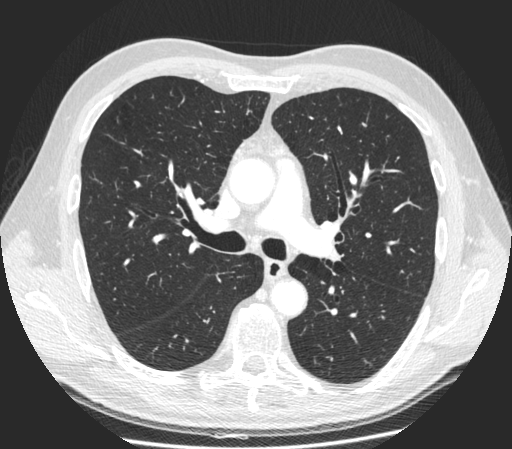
CT of the chest, series of three axial images, cranial to caudal, lung window.
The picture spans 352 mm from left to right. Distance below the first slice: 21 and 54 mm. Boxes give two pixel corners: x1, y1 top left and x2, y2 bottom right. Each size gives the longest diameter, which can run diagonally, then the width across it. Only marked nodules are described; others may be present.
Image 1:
No nodule is recorded at this level.
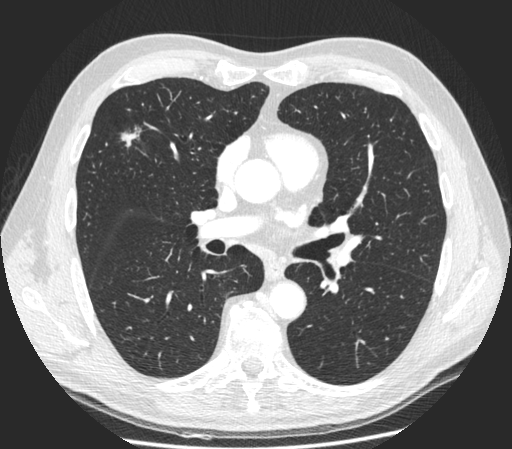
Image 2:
There is a lobulated or irregular solid nodule in the right mid lung, anteriorly, surrounded by aerated lung, measuring about 1.2 x 1.0 cm. Position: x1=122 y1=132 x2=137 y2=147.
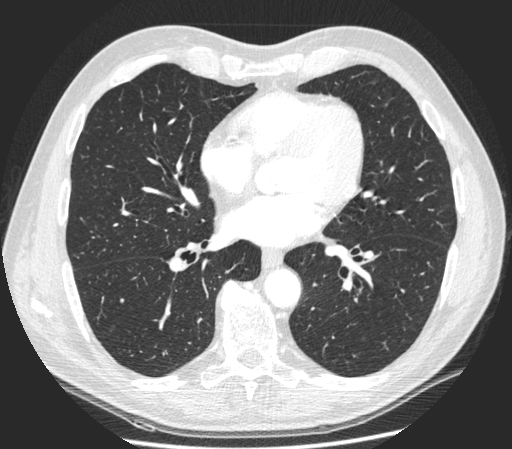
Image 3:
No marked nodule on this slice.
IMPRESSION: Solid nodule in the right mid lung. It is 1.2 x 1.0 cm at its widest and spans 9 mm craniocaudally.